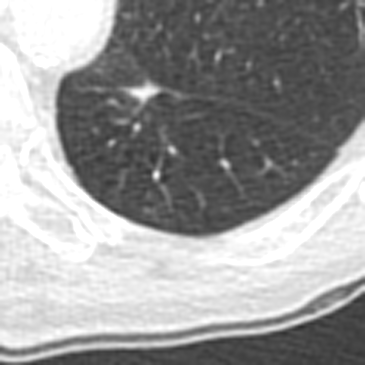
CT of the chest, series of five enlarged axial images, cranial to caudal, lung window (level -600, width 1500 HU).
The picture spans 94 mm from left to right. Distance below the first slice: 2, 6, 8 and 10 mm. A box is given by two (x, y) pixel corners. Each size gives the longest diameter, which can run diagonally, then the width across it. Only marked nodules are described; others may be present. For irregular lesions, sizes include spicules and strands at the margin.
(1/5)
A solid nodule is seen in the lung; it measures about 9 x 5 mm on this slice. This slice passes near its upper edge. Location on the image: (125, 84)-(158, 102).
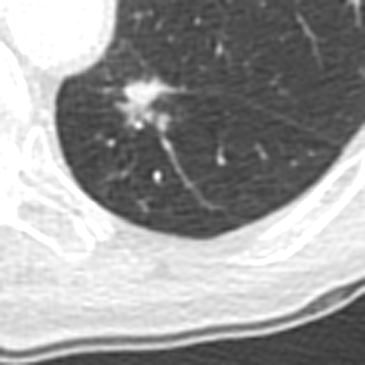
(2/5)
There is an irregular nodule or cluster of touching nodules in the lung, measuring about 16 x 13 mm. Its bounding box is (120, 79)-(178, 133).
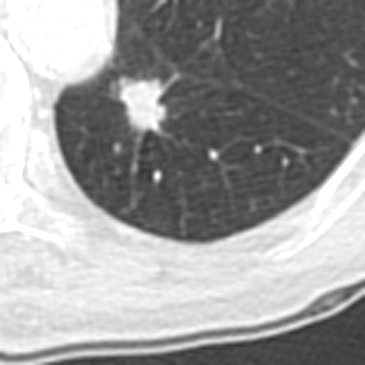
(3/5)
A solid nodule is seen in the lung; it measures about 18 x 13 mm on this slice. It is of uniform soft-tissue density and hides the vessels within it. It lies within (119, 78)-(167, 136).
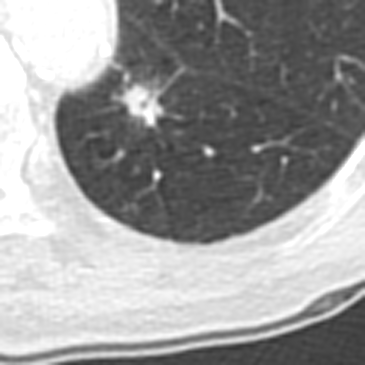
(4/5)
There is a solid nodule in the lung, measuring about 15 x 10 mm. Its bounding box is (109, 84)-(164, 127).
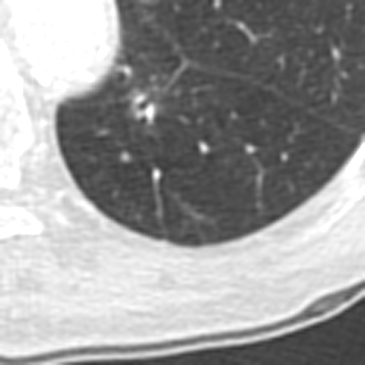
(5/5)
Solid nodule in the lung, about 10 x 7 mm. This slice passes near its lower edge. Its bounding box is (131, 94)-(158, 127).
Impression: Solid nodule in the lung. It has a volume of about 1.1 mL and a craniocaudal extent of 13 mm.